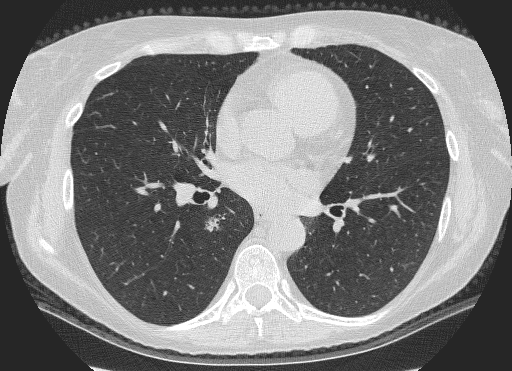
CT of the lungs, series of six axial images, cranial to caudal, lung window.
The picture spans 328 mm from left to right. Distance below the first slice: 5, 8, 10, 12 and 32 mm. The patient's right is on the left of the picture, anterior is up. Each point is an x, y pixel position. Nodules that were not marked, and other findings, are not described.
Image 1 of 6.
This slice shows a nodule of about 10 by 9 mm in the right lung. It is larger on the slices below. Position: (211, 224).
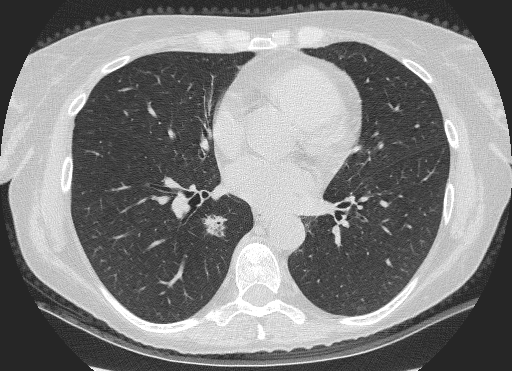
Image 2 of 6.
It measures about 16 by 15 mm on this slice. This is its widest level. It lies at (214, 225).
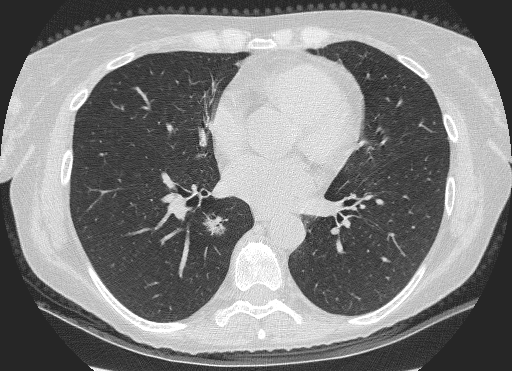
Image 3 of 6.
About 15 by 14 mm here. Position: (215, 227).
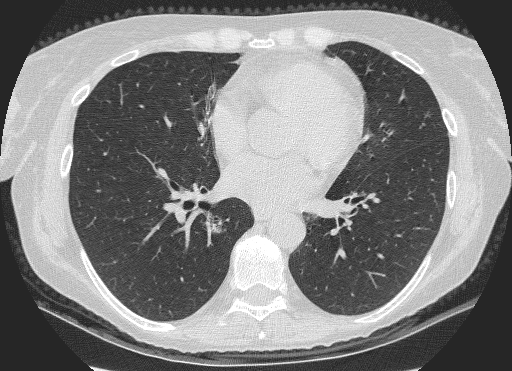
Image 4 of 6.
It measures about 9 by 7 mm on this slice. It is larger on the slices above. Position: (217, 228).
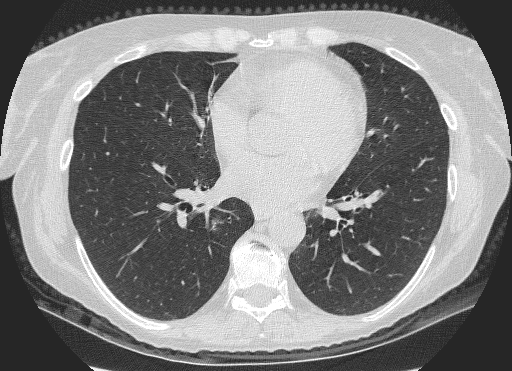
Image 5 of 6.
It measures about 8 by 6 mm on this slice. This slice passes near its lower edge. It lies at (214, 223).
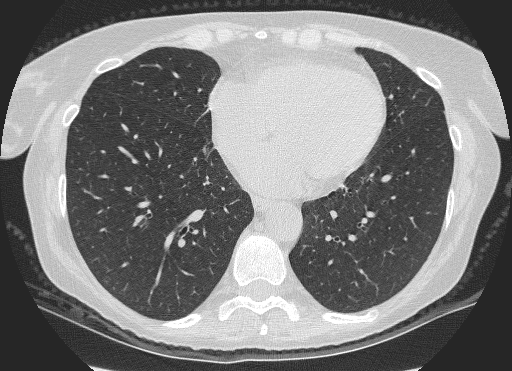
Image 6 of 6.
No nodule is recorded at this level.
Conclusion: Nodule in the right lung. It has a volume of about 1.2 mL and a craniocaudal extent of 16 mm.